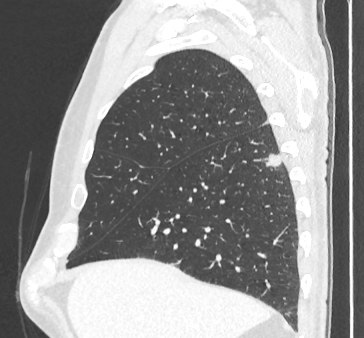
Thoracic CT, contrast-enhanced, sagittal reformatted image, lung window (level -600, width 1500 HU).
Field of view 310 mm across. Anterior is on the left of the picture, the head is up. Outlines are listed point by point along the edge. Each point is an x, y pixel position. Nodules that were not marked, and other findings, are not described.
- Findings: There is a solid nodule in the lung, posterior, measuring about 16 x 13 mm.
- Appearance: It is of uniform soft-tissue density and hides the vessels within it.
- Position: 265,162 266,167 279,166 280,165 279,160 280,156 279,155 270,155 269,160 267,162.
- Impression: Solid nodule in the lung, 16 mm.